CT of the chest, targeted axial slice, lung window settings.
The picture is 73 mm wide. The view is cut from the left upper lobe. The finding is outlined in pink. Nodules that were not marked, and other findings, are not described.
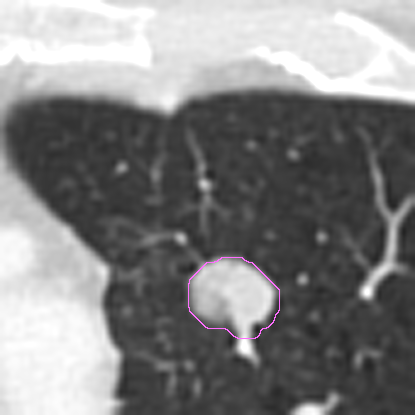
There is a solid pulmonary nodule in the left upper lobe, away from the chest wall, measuring about 1.6 x 1.3 cm.